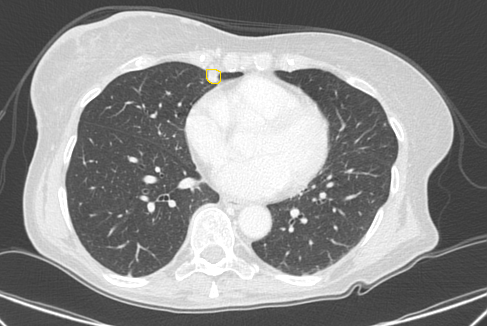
Chest CT, contrast-enhanced, transverse slice, lung window settings.
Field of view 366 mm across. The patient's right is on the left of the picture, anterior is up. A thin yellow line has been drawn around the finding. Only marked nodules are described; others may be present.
- Findings: There is a solid nodule in the right lung, anterior, measuring about 1.2 x 1.0 cm.
- Impression: 1.2 cm solid nodule in the right lung.